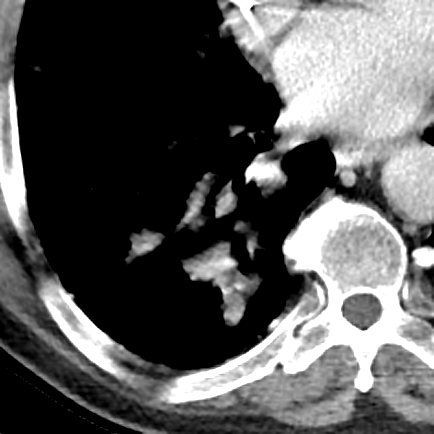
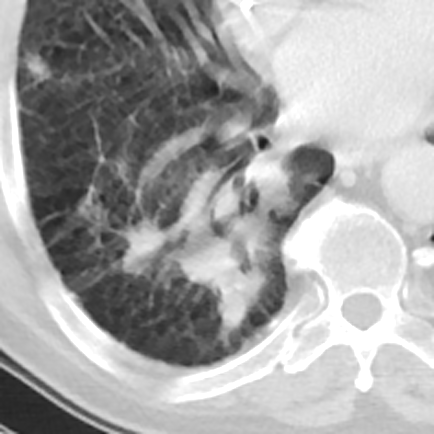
CT of the lungs, enlarged transverse slice, mediastinal window, then lung window.
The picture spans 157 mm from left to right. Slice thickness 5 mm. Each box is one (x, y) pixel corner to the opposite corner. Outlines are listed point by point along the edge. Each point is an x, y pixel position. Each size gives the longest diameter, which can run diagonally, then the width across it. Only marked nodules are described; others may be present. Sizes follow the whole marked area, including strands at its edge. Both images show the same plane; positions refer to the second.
FINDINGS: At least three lesions are seen on this slice. (1) 12 x 9 mm nodule, subpleural, within (26, 55) to (52, 84). (2) 39 x 24 mm irregular mass or group of merging nodules, outline 85,192 81,222 129,246 125,266 136,275 153,269 166,246 183,237 185,224 163,230 153,221 108,232 100,198. (3) 62 x 38 mm group of merging nodules or irregular mass, outline 259,180 261,206 248,217 240,191 209,208 165,263 217,295 222,341 264,283 264,270 244,262 255,264 267,213 297,207 297,187.
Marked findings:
Multiple pulmonary lesions, up to 62 mm here.